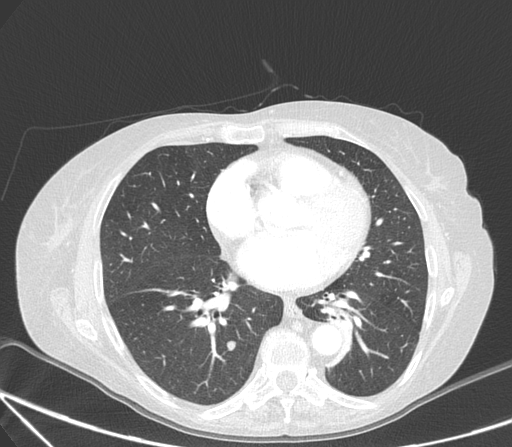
Chest CT, contrast-enhanced, whole-chest slice followed by magnified views.
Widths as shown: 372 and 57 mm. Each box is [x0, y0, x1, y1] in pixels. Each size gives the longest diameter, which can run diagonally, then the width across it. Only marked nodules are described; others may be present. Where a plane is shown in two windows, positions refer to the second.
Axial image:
There is a solid nodule in the right lower lobe, posterior, surrounded by aerated lung, measuring about 0.9 x 0.7 cm. Position: [227, 341, 236, 351].
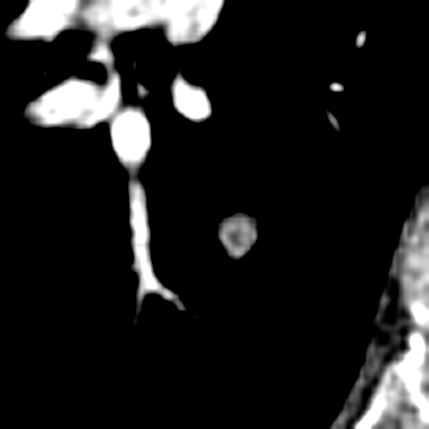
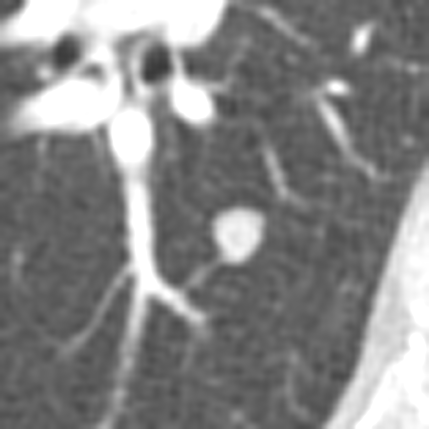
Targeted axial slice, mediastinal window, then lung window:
This slice shows a solid nodule of about 0.9 x 0.7 cm in the lung, surrounded by aerated lung. Position: [215, 209, 268, 268].
IMPRESSION: Solid nodule in the right lower lobe, up to 0.9 cm on these images.